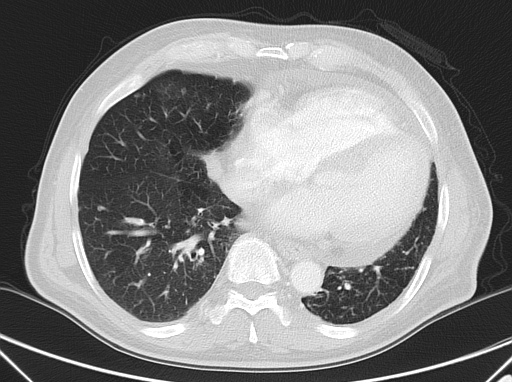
Thoracic CT with intravenous contrast, axial image, lung window (level -450, width 1500 HU).
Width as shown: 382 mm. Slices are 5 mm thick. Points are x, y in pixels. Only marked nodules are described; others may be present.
This slice shows a lung nodule of about 4 mm in the right lung. Location on the image: (99, 208).